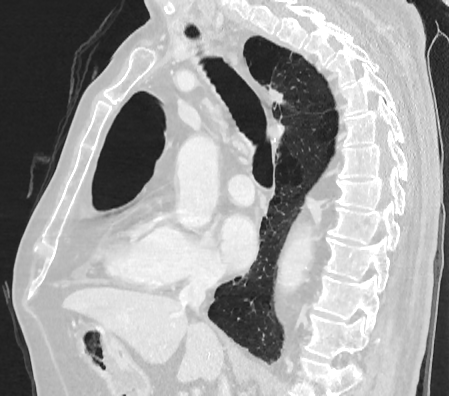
Chest CT, sagittal reformat, lung window.
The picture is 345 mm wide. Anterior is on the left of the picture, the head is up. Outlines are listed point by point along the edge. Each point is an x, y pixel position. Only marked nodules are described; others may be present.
On this image: This plane shows a solid pulmonary nodule of about 14 by 10 mm. It is dense throughout, with no ground-glass part. Its edge follows (270, 88) (269, 91) (270, 98) (276, 102) (282, 102) (283, 101) (282, 93) (279, 93) (278, 91).
Impression: Solid pulmonary nodule in the lung, 14 mm.